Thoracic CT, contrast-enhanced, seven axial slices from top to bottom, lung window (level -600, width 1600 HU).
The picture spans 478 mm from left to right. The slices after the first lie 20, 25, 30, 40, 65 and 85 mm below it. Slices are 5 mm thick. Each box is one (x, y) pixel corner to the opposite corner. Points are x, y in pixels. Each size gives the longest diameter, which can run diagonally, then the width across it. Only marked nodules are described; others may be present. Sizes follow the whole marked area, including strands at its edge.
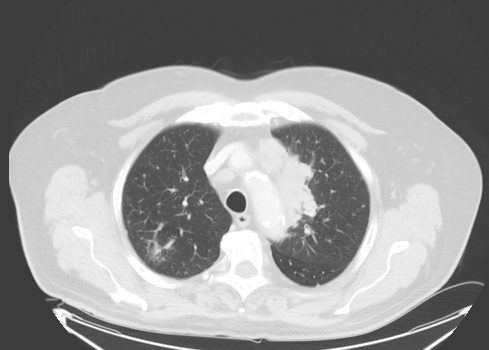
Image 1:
This slice shows four pulmonary lesions. (1) 3 mm nodule in the upper zone of the right lung, at (129, 222). (2) 4 mm nodule in the upper zone of the right lung, at (144, 176). (3) Nodule, 22 x 16 mm, in the right upper lung, posterior, within (148, 241) to (164, 261). (4) 90 x 47 mm solid mass in the upper zone of the left lung, against the mediastinum or hilum, within (259, 137) to (316, 226).
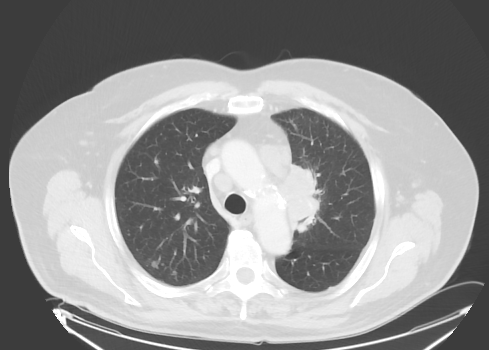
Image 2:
This slice shows at least six lesions. (1) 3 mm nodule in the right upper lung, close to the pleura, at (128, 230). (2) Nodule, 4 mm, in the right upper lung, subpleural, at (128, 235). (3) Nodule, 4 mm, in the right upper zone, posterior, peripheral, at (137, 250). (4) 10 x 8 mm nodule in the right upper lung, posteriorly, peripheral, within (150, 260) to (159, 269). (5) 3 mm nodule in the upper zone of the right lung, posteriorly, subpleural, at (163, 264). (6) Irregular mass or group of merging nodules, 94 x 43 mm, in the left upper zone, abutting the mediastinal or hilar structures, within (262, 146) to (322, 233).
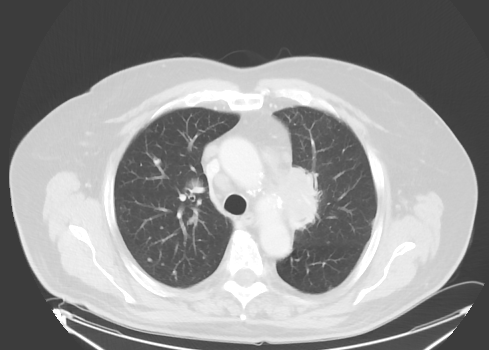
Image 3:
There are three pulmonary lesions on this slice. (1) Nodule, 8 x 4 mm, in the right upper zone, posterior, within (148, 258) to (154, 263). (2) 6 mm nodule in the upper zone of the right lung, posterior, at (175, 273). (3) Solid mass, 65 x 38 mm, in the upper zone of the left lung, within (280, 165) to (319, 230).
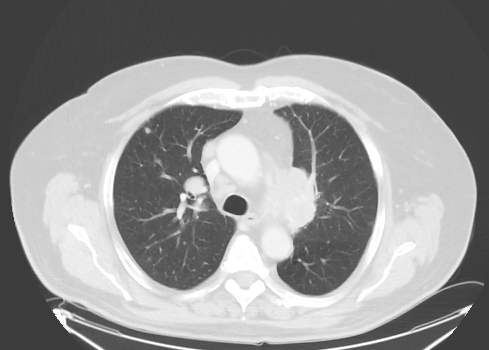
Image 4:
Three lesions are seen on this slice. (1) Nodule, 8 mm, in the right upper lung, anterior, peripheral, within (145, 127) to (151, 134). (2) Solid lesion, 22 x 19 mm, in the right upper zone, against the mediastinum or hilum, within (183, 176) to (204, 195). (3) Solid mass, 65 x 39 mm, in the upper zone of the left lung, within (278, 166) to (315, 232).
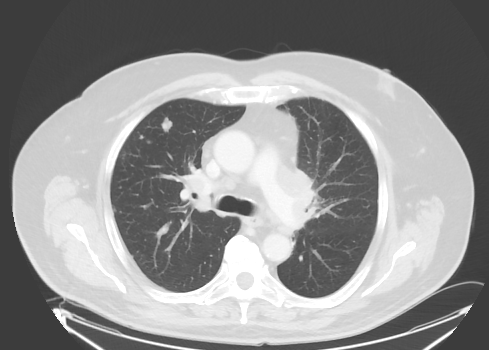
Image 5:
This slice shows at least five lesions. (1) 6 x 4 mm nodule in the right lung, anterior, close to the pleura, at (141, 136). (2) Nodule, 5 x 3 mm, in the right lung, anteriorly, away from the chest wall, at (149, 142). (3) 15 x 12 mm nodule in the right lung, anteriorly, within (161, 117) to (172, 132). (4) 17 x 14 mm solid lesion in the right upper lung, within (187, 177) to (202, 190). (5) 58 x 31 mm group of merging nodules or irregular mass in the upper zone of the left lung, within (282, 168) to (316, 227).
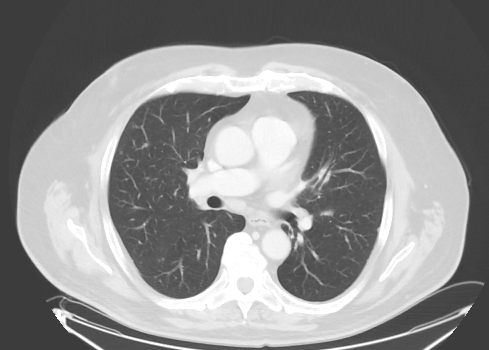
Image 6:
This slice shows four pulmonary nodules. (1) Nodule, 5 x 3 mm, in the right mid lung, subpleural, at (121, 153). (2) 4 mm nodule in the right mid zone, at (127, 165). (3) 6 mm nodule in the mid zone of the right lung, anterior, surrounded by aerated lung, at (146, 145). (4) Nodule, 4 mm, in the right mid lung, posteriorly, surrounded by aerated lung, at (163, 259).
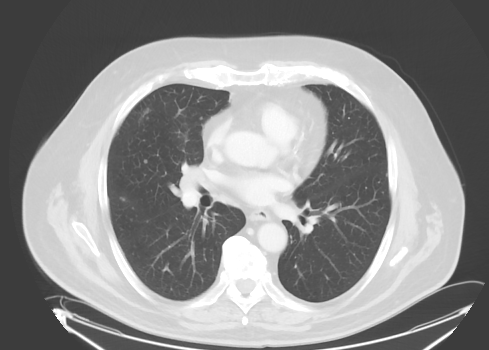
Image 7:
There are three pulmonary nodules on this slice. (1) 6 x 3 mm nodule in the right mid zone, at (123, 199). (2) Nodule, 5 mm, in the mid zone of the right lung, away from the chest wall, at (145, 160). (3) Nodule, 5 mm, in the right mid zone, anteriorly, at (200, 118).
Conclusion: These slices show multiple lesions in both lungs.